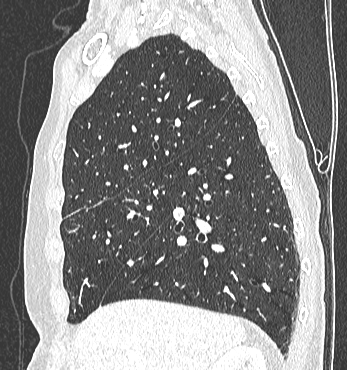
Chest CT, sagittal reformatted image, lung window settings.
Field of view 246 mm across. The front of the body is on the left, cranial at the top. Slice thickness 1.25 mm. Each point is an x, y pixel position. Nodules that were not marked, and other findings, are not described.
On this image: Nodule in the lower zone, anteriorly, about 4 mm. Location on the image: (130, 262).